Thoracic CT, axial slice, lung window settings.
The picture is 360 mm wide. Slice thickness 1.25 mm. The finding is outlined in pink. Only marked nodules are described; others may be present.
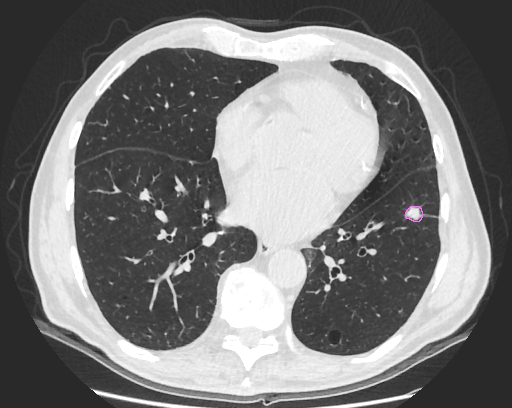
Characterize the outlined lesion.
A solid pulmonary nodule is seen in the left lower zone; it measures about 11 by 11 mm on this slice.